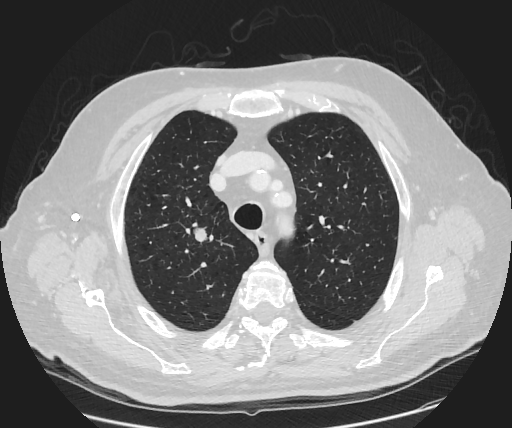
CT of the chest, axial image, lung window (level -450, width 1500 HU).
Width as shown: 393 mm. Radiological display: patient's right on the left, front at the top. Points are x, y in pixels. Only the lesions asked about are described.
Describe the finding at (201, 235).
Solid nodule in the right upper lobe, surrounded by aerated lung, about 14 x 11 mm. It is dense throughout, with no ground-glass part.